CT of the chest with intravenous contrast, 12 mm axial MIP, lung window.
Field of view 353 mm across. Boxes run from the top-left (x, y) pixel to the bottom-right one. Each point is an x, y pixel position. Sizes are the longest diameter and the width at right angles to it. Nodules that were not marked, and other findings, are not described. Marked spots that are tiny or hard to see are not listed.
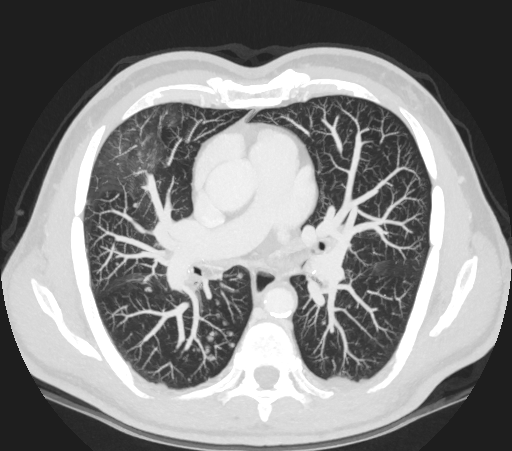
This projection shows at least five nodules. (1) Pulmonary nodule, 0.4 x 0.4 cm, in the right mid zone, at (148, 289). (2) Pulmonary nodule, 0.3 x 0.2 cm, in the right mid zone, posterior, at (207, 351). (3) Pulmonary nodule, 1.0 x 0.7 cm, in the right mid lung, posteriorly, within (206, 331) to (216, 342). (4) Pulmonary nodule, 0.7 x 0.5 cm, in the mid zone of the right lung, posteriorly, within (206, 355) to (216, 362). (5) 0.4 x 0.4 cm pulmonary nodule in the right mid lung, posterior, at (232, 345).